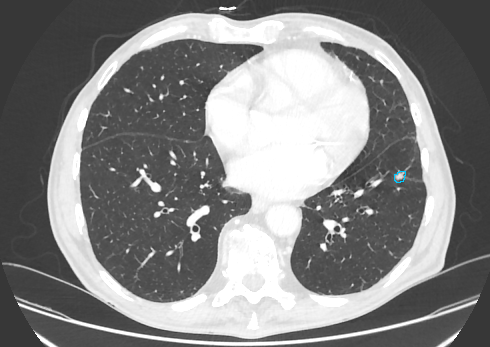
Thoracic CT, contrast-enhanced, axial slice through the lower lungs, lung window (level -600, width 1500 HU).
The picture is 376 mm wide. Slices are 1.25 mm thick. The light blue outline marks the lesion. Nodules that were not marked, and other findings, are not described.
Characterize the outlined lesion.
Solid lung nodule in the left lower lung, about 0.9 x 0.7 cm.